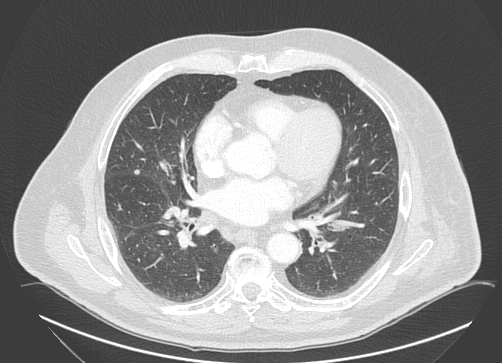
Chest CT, contrast-enhanced, axial image, lung window settings.
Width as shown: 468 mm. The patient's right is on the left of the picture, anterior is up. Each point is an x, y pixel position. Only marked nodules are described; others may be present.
FINDINGS: Pulmonary nodule in the right mid lung, away from the chest wall, about 6 mm. It lies at (137, 172).
Summary: Right mid zone: pulmonary nodule, 6 mm.